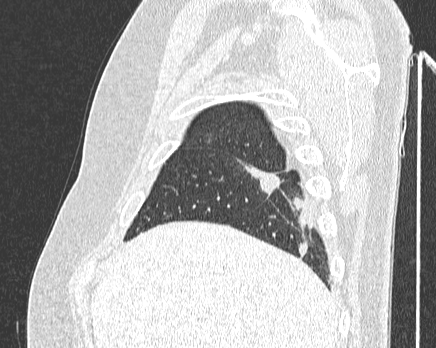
CT of the lungs, contrast-enhanced, sagittal reformatted image, lung window settings.
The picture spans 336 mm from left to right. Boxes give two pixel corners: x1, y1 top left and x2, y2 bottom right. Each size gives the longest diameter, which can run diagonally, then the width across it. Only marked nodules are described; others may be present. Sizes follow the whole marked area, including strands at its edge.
{"findings": "This plane shows two pulmonary lesions. (1) Solid nodule, 3.2 x 1.8 cm, in the mid lung, within x1=245 y1=165 x2=280 y2=195. (2) Solid mass, 4.6 x 1.6 cm, in the lower lobe, posterior, within x1=294 y1=197 x2=316 y2=256.", "impression": "Multiple pulmonary lesions, up to 4.6 cm here."}